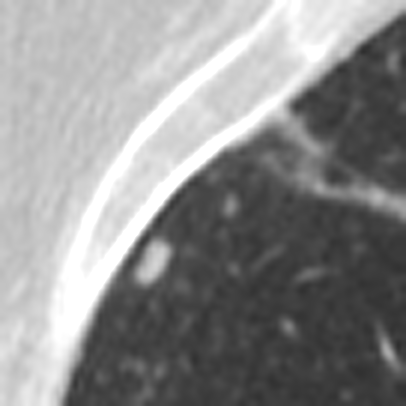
CT of the lungs, enlarged axial image, lung window (level -500, width 1500 HU).
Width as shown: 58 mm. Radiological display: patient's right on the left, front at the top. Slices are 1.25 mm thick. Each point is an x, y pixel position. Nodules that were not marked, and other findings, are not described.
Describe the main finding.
A solid nodule is seen in the lung; it measures about 7 by 5 mm on this slice.
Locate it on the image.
It lies at (153, 273).